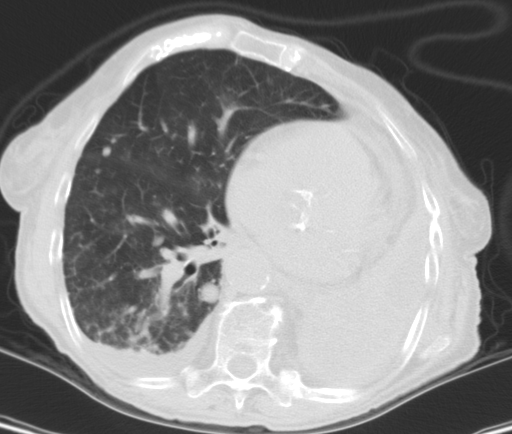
CT of the chest, seven axial slices from top to bottom, lung window settings.
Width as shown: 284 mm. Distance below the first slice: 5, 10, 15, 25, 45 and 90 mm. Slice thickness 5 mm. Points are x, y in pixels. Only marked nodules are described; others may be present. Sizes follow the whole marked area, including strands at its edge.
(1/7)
At least four lesions are seen on this slice. (1) Irregular nodule or cluster of touching nodules, 4 x 2 mm, in the right lung, at (97, 170). (2) Nodule, 6 mm, in the right lung, subpleural, at (107, 150). (3) Nodule, 4 mm, in the right lung, at (114, 141). (4) Irregular mass or group of merging nodules, 73 x 30 mm, in the right lung, posterior, at (139, 360).
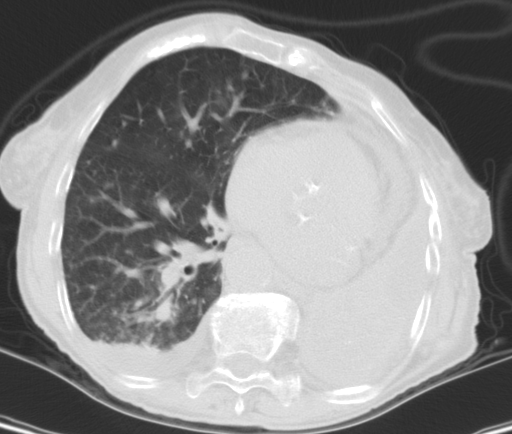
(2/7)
This slice shows at least three lesions. (1) 65 x 26 mm group of merging nodules or irregular mass in the right lung, posterior, at (143, 356). (2) 4 mm nodule, surrounded by aerated lung, at (189, 142). (3) 5 mm nodule, anteriorly, close to the pleura, at (246, 74).
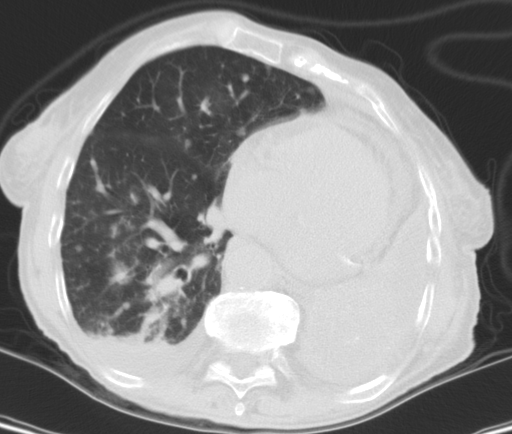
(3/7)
At least nine lesions are seen on this slice. (1) 4 mm nodule in the right lung, subpleural, at (79, 248). (2) Solid nodule, 14 x 12 mm, in the right lung, posteriorly, at (119, 275). (3) 7 x 4 mm nodule in the right lung, posteriorly, surrounded by aerated lung, at (126, 305). (4) Group of merging nodules or irregular mass, 66 x 59 mm, in the right lung, posteriorly, at (147, 350). (5) Nodule, 5 mm, posterior, close to the pleura, at (183, 322). (6) 5 mm nodule, away from the chest wall, at (187, 142). (7) 5 mm nodule, away from the chest wall, at (193, 175). (8) 7 x 5 mm nodule, at (241, 131). (9) Nodule, 6 mm, anteriorly, close to the pleura, at (244, 78).
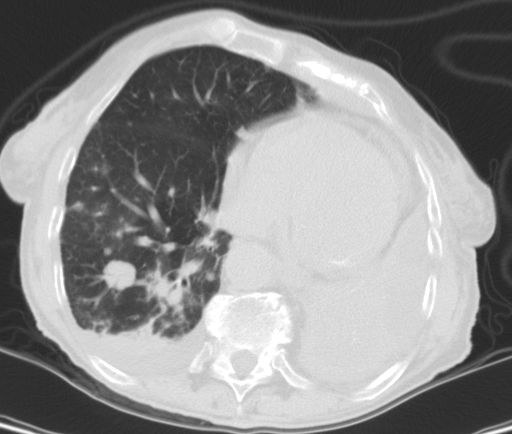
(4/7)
This slice shows at least five lesions. (1) 8 x 6 mm nodule in the right lung, close to the pleura, at (78, 206). (2) 6 x 4 mm nodule in the right lung, surrounded by aerated lung, at (107, 252). (3) 20 x 17 mm solid nodule in the right lung, posterior, surrounded by aerated lung, at (120, 276). (4) Irregular mass or group of merging nodules, 70 x 30 mm, in the right lung, posterior, at (142, 352). (5) Nodule, 7 mm, posterior, close to the pleura, at (209, 276).
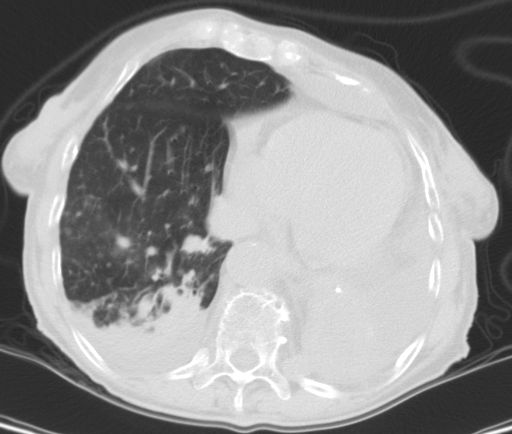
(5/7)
This slice shows at least six lesions. (1) Nodule, 9 mm, in the right lung, away from the chest wall, at (123, 242). (2) Nodule, 4 x 2 mm, in the right lung, posteriorly, away from the chest wall, at (127, 261). (3) Irregular mass or group of merging nodules, 76 x 60 mm, in the right lung, posteriorly, at (165, 332). (4) Nodule, 7 mm, in the right lung, posterior, surrounded by aerated lung, at (150, 251). (5) Nodule, 8 x 4 mm, in the right lung, posteriorly, at (157, 274). (6) 6 mm nodule, at (210, 167).
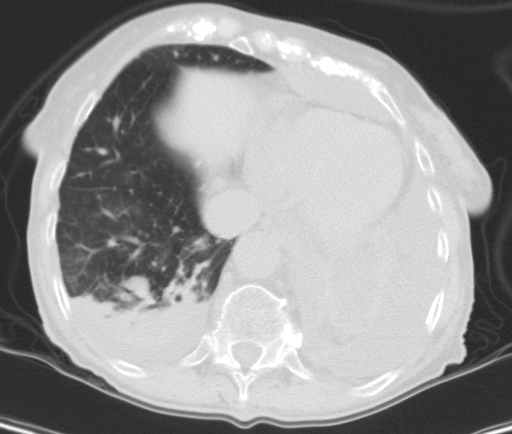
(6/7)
At least five lesions are seen on this slice. (1) 6 mm nodule in the right lung, posterior, away from the chest wall, at (112, 243). (2) Irregular mass or group of merging nodules, 79 x 54 mm, in the right lung, posteriorly, at (135, 327). (3) 4 x 2 mm nodule, anteriorly, peripheral, at (175, 53). (4) 5 mm nodule, posteriorly, away from the chest wall, at (177, 229). (5) 4 mm nodule, anterior, peripheral, at (216, 56).
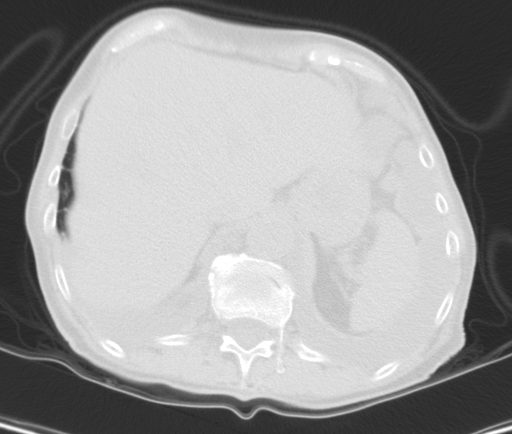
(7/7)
This slice shows a group of merging nodules or irregular mass of about 82 x 47 mm in the right lung, posterior. Location on the image: (143, 325).
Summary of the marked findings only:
These slices show multiple lesions.